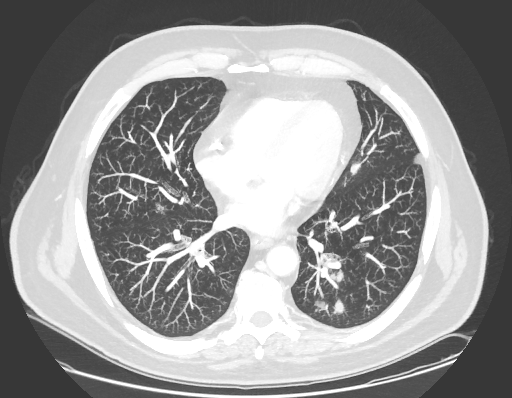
Chest CT with intravenous contrast, axial MIP over 9 mm, lung window (level -600, width 1500 HU).
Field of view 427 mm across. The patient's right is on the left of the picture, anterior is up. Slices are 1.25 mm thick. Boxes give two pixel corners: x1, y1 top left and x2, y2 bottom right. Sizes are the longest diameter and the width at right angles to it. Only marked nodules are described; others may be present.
Findings: Four nodules are seen on this projection. (1) Solid nodule, 12 x 9 mm, in the left lung, posterior, within x1=315 y1=298 x2=328 y2=309. (2) Solid nodule, 14 x 12 mm, in the left lower lobe, posterior, within x1=330 y1=268 x2=344 y2=283. (3) 14 x 8 mm solid nodule in the left lower lobe, posteriorly, within x1=334 y1=299 x2=344 y2=314. (4) 13 x 8 mm solid nodule in the lower zone of the left lung, within x1=350 y1=162 x2=360 y2=176.
IMPRESSION: Multiple pulmonary nodules in the left lung, up to 14 mm here.